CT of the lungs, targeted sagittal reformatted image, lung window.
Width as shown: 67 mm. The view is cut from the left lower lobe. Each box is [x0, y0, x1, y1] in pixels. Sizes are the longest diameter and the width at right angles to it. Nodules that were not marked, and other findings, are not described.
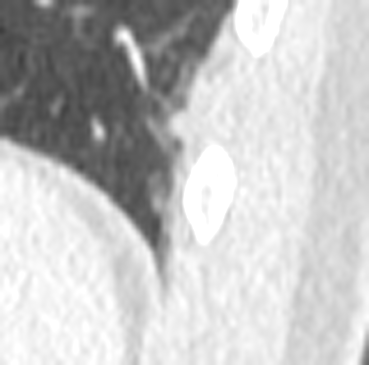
{"findings": "This plane shows a solid nodule of about 4 mm in the left lower lobe.", "position": "It lies within [170, 111, 188, 132]."}